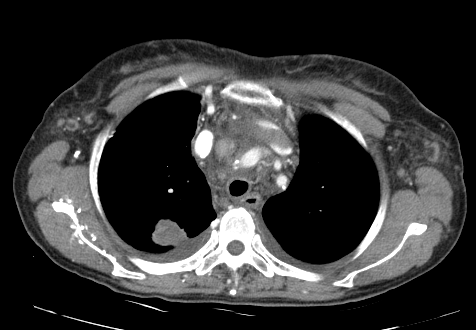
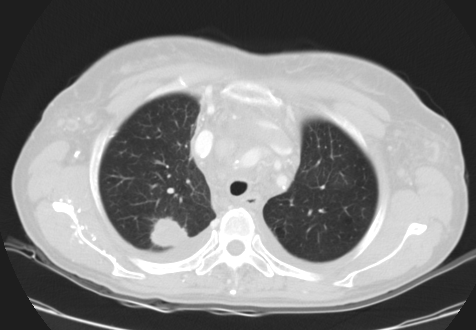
CT of the lungs, contrast-enhanced, axial image, mediastinal window, then lung window.
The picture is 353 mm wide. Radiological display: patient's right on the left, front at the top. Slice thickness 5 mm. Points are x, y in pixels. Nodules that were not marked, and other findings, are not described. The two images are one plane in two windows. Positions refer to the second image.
FINDINGS: There is a solid mass in the right lung, posterior, measuring about 31 x 23 mm. Location on the image: (165, 232).
Impression: 31 mm solid mass in the right lung.